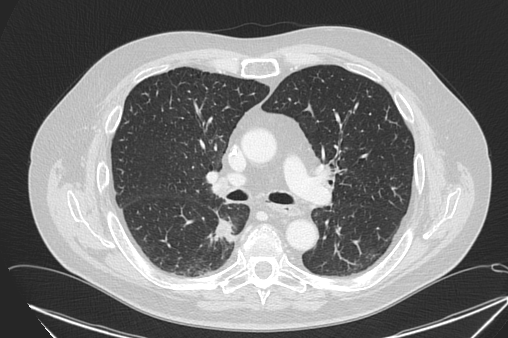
Chest CT, contrast-enhanced, an overview slice, then enlarged views.
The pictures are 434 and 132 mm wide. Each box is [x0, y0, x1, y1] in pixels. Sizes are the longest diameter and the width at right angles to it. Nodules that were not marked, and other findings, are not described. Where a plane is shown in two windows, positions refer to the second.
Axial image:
A solid nodule is seen in the right mid lung, posterior; it measures about 2.4 x 2.1 cm on this slice. Position: [214, 218, 236, 243].
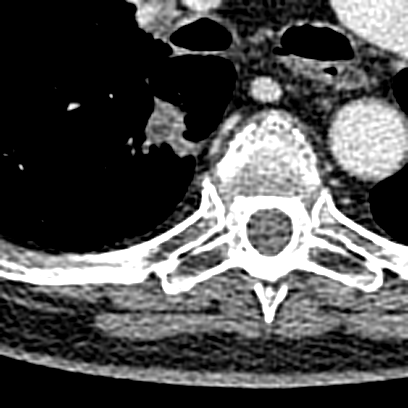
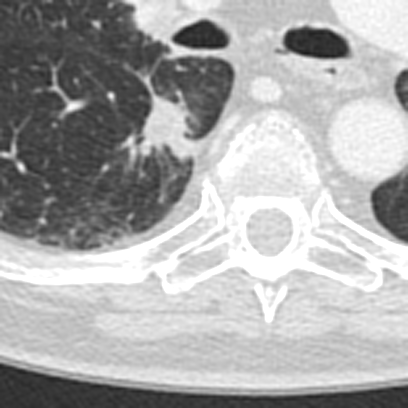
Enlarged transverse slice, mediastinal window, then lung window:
It measures about 2.4 x 2.1 cm on this slice. It is of soft-tissue attenuation, about 10 HU. Location on the image: [140, 95, 199, 162].
Conclusion: Solid nodule in the right mid lung, up to 2.4 cm on these images.